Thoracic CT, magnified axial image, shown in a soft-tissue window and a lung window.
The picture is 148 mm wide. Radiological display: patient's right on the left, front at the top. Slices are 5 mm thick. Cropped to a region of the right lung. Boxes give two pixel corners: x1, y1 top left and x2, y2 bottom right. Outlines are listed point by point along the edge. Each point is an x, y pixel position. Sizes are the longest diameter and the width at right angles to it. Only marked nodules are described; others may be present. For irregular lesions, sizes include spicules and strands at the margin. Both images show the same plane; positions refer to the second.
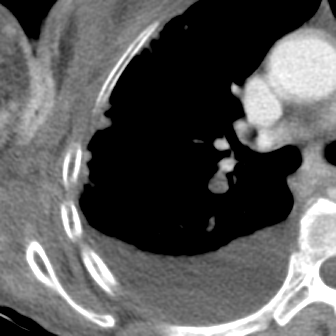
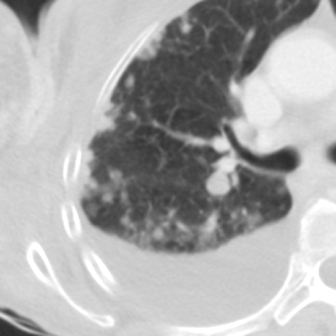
This slice shows at least seven lesions. (1) Group of merging nodules or irregular mass, 47 by 21 mm, in the right lung, in contact with the chest wall pleura, within x1=80 y1=101 x2=124 y2=201. (2) 19 by 7 mm nodule in the right lung, outline 167,27 137,54 138,58 152,57 158,53 165,39. (3) Irregular nodule or cluster of touching nodules, 24 by 10 mm, in the right lung, in contact with the chest wall pleura, outline 176,209 171,211 169,221 158,224 153,232 138,232 133,242 149,247 152,235 155,239 164,239 166,232 162,228 171,227. (4) Nodule, 8 by 5 mm, in the right lung, within x1=180 y1=15 x2=190 y2=33. (5) 9 by 6 mm nodule in the right lung, subpleural, outline 177,244 183,245 191,241 195,235 191,232 182,232 178,236. (6) 20 by 11 mm nodule in the right lung, outline 216,210 210,216 207,230 200,233 196,243 196,250 210,248 225,236 218,224. (7) 16 by 9 mm cluster of touching nodules or irregular nodule in the right lung, outline 228,224 239,226 246,223 250,228 262,218 262,215 254,211 241,218 233,211 235,219 229,221.